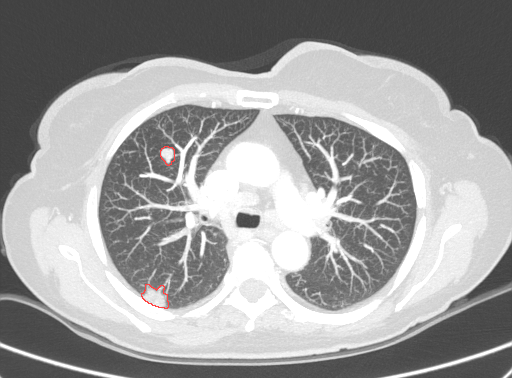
Chest CT, contrast-enhanced, axial MIP over 10 mm, lung window settings.
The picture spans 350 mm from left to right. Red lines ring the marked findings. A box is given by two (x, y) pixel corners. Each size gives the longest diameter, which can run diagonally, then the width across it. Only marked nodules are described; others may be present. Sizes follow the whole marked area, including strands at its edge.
This projection shows at least two nodules. (1) 21 by 15 mm irregular nodule or cluster of touching nodules in the right lung, posteriorly, within (142, 285)-(167, 307). (2) 12 by 9 mm solid pulmonary nodule in the right lung, anterior, within (161, 147)-(173, 164).